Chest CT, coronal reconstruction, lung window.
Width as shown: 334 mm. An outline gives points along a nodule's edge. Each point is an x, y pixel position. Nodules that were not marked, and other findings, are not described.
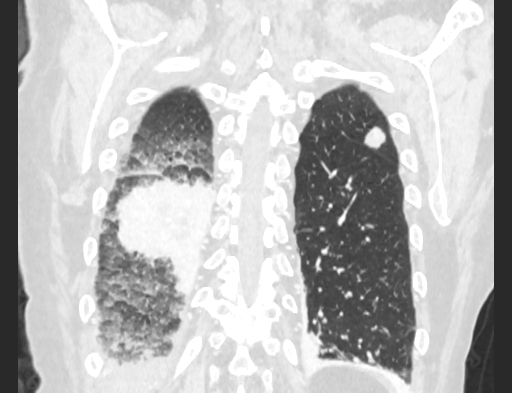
Findings: Solid nodule in the left upper lung, about 1.4 x 1.3 cm. It is dense throughout, with no ground-glass part. Its outline runs through 373,127 373,129 368,132 366,136 366,143 373,147 378,147 382,143 384,143 385,134 380,127.